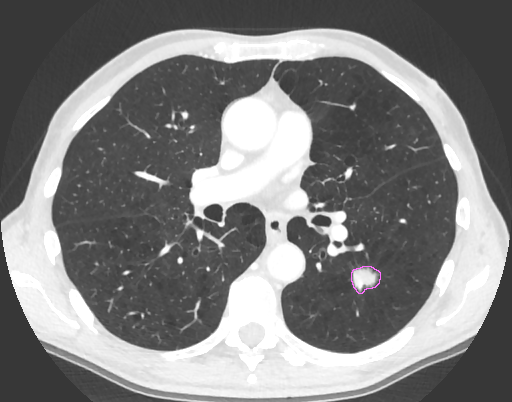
Chest CT with intravenous contrast, transverse slice, lung window (level -600, width 1500 HU).
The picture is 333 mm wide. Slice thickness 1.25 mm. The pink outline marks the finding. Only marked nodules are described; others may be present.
Description: There is a solid pulmonary nodule in the left mid zone, posterior, away from the chest wall, measuring about 1.9 x 1.6 cm.
Summary: 1.9 cm solid pulmonary nodule in the left mid lung.